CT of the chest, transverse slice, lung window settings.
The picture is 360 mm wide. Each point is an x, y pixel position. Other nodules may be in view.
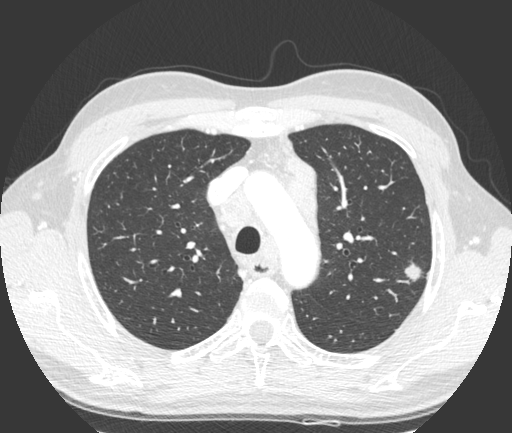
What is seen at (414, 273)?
Solid lung nodule in the upper zone of the left lung, about 1.1 x 1.0 cm.